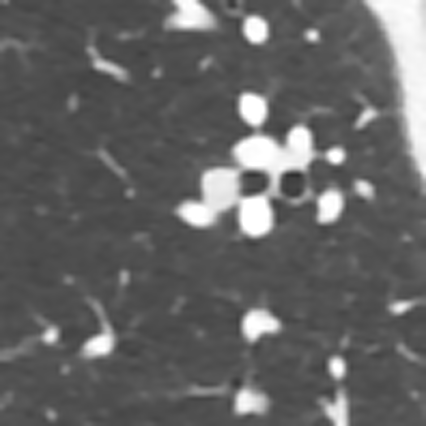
CT of the chest, magnified axial image, lung window.
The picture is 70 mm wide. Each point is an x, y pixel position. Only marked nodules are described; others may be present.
- Findings: Round solid lesion in the lung, away from the chest wall, about 8 mm.
- Appearance: It is dense throughout, with no ground-glass part.
- Position: (219, 189).
- Impression: 8 mm solid lesion in the lung.